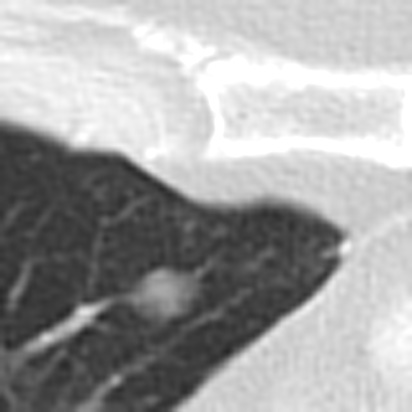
Chest CT, transverse slice, magnified, lung window settings.
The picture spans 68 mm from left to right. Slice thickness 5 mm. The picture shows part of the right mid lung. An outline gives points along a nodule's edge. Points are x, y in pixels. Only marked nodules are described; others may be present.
{"findings": "This slice shows an ovoid nodule of about 14 by 10 mm in the right mid zone, surrounded by aerated lung.", "position": "140,269 129,286 129,305 152,323 182,318 205,289 205,276 197,268 152,263.", "impression": "14 mm nodule in the right mid zone."}